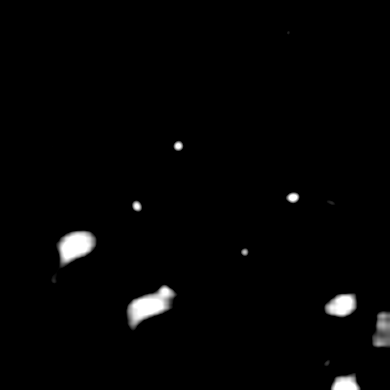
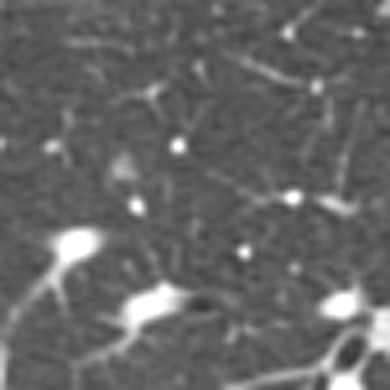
CT of the chest, one nodule in several planes.
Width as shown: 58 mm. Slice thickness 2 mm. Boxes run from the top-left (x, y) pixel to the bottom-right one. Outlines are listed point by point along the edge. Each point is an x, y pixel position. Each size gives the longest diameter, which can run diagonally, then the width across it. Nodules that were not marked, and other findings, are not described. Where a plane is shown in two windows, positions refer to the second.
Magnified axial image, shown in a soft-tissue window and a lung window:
This slice shows a nodule of about 4 mm in the lung, surrounded by aerated lung. Its edge follows 121,157 115,174 123,181 138,180 129,159.
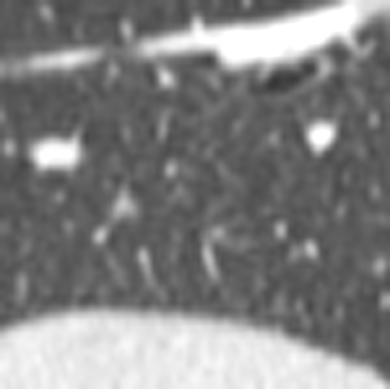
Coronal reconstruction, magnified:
A nodule is seen in the lung; it measures about 3 mm on this plane. Its bounding box is (119, 195) to (135, 214).
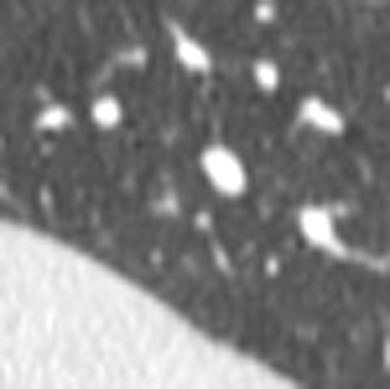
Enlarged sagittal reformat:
There is a nodule in the lung, measuring about 3 mm. Location on the image: (165, 195) to (180, 214).
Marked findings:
Nodule in the lung. It measures 4 mm on its widest slice and 3 mm from top to bottom, volume about 20 mm³.